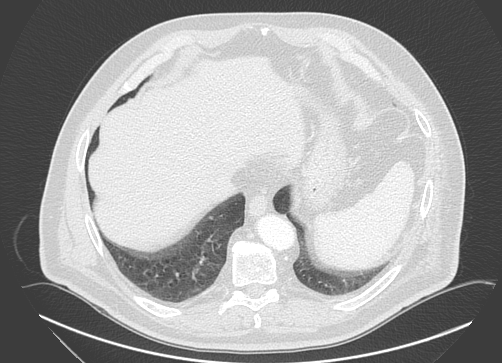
CT of the lungs, contrast-enhanced, axial slice, lung window settings.
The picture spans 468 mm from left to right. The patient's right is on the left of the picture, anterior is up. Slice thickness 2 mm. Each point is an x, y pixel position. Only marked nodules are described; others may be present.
- Findings: There is a lung nodule in the right lower zone, measuring about 0.5 x 0.4 cm.
- Position: (211, 217).
- Impression: Lung nodule in the lower zone of the right lung, 0.5 cm.